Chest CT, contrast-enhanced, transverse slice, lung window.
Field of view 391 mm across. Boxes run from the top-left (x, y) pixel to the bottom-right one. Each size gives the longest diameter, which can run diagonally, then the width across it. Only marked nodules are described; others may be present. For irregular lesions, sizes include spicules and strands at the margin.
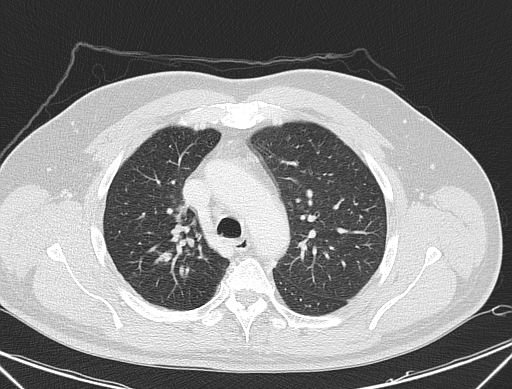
This slice shows at least three nodules. (1) Solid nodule, 17 by 8 mm, in the right upper lung, within (152, 252) to (172, 264). (2) 26 by 12 mm cluster of touching nodules or irregular nodule in the right upper zone, within (172, 205) to (187, 235). (3) Nodule, 8 by 5 mm, in the upper zone of the right lung, within (190, 216) to (196, 225).